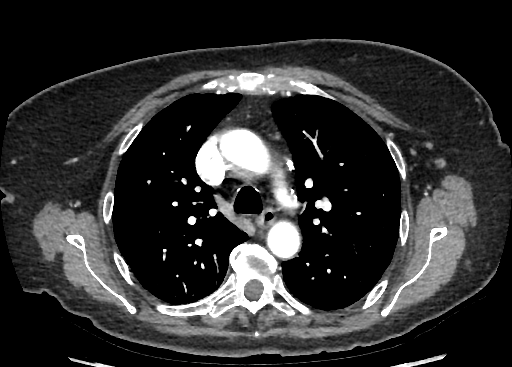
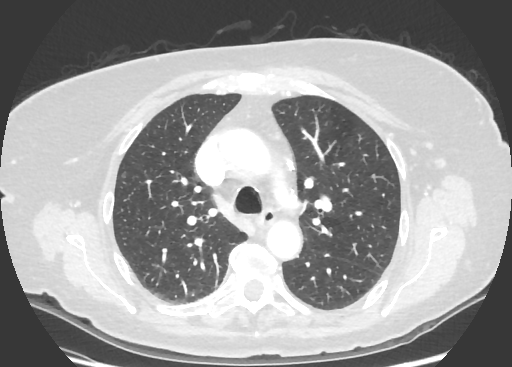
Thoracic CT, axial image, shown in a soft-tissue window and a lung window.
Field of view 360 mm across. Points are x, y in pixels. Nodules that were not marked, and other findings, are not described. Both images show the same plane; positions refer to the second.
Findings: Nodule in the upper zone of the right lung, subpleural, about 5 mm. Distance to the pleura is about 3 mm. Location on the image: (124, 175).
Conclusion: Right upper lung: nodule, 5 mm.